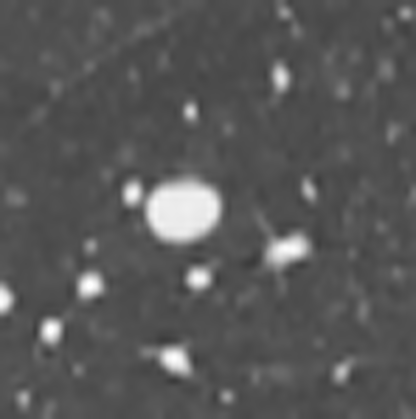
CT of the lungs, enlarged sagittal reformatted image, lung window.
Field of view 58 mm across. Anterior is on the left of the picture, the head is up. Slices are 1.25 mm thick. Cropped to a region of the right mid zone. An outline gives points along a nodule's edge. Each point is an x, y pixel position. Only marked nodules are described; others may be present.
Findings: There is a solid nodule in the right mid zone, measuring about 1.1 x 1.0 cm. It is of uniform soft-tissue density and hides the vessels within it. Its edge follows (161, 179) (155, 196) (160, 238) (204, 239) (222, 211) (222, 190) (201, 178).
Summary: 1.1 cm solid nodule in the right mid lung.